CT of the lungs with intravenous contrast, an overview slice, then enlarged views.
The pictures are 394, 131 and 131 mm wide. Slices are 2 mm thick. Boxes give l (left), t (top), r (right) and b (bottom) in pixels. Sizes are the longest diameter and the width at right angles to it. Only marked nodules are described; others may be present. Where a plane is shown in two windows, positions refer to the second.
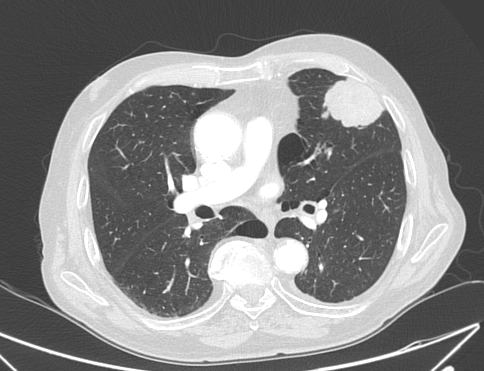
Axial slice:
There is a solid lung mass in the mid zone of the left lung, anteriorly, abutting the pleura, measuring about 49 x 39 mm. Location on the image: l=324, t=78, r=383, b=126.
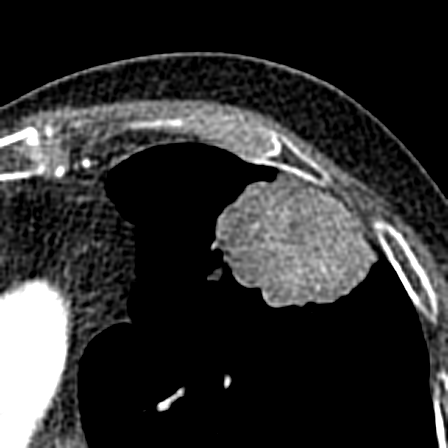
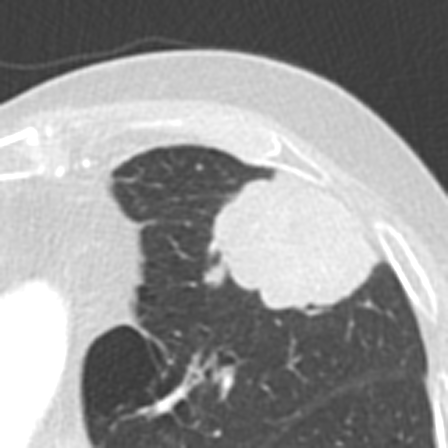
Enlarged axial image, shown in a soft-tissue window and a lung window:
There is a solid lung mass in the mid zone of the left lung, against the costal pleura, measuring about 49 x 39 mm. It is of soft-tissue attenuation, about 40 HU. Location on the image: l=211, t=174, r=377, b=308.
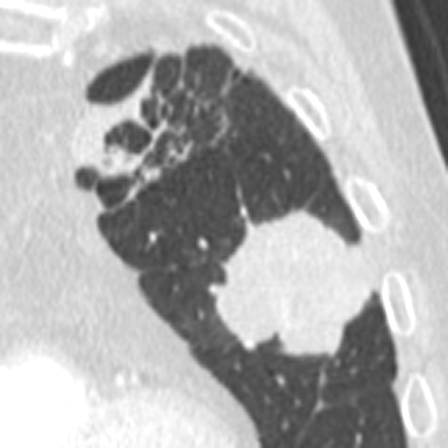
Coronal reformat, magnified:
Solid lung mass in the mid zone of the left lung, about 47 x 42 mm. Its bounding box is l=217, t=215, r=375, b=354.
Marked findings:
Solid lung mass in the mid zone of the left lung. It has a volume of about 34 mL and a craniocaudal extent of 41 mm.